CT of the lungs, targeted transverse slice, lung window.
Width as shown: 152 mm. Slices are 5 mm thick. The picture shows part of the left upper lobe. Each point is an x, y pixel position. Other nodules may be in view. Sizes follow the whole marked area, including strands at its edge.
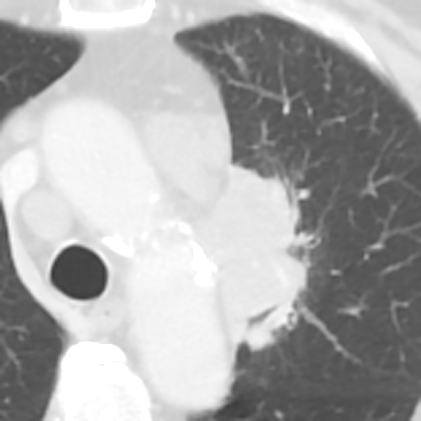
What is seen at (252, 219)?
Irregular mass or group of merging nodules in the left upper lobe, against the mediastinum or hilum, about 9.4 x 4.3 cm.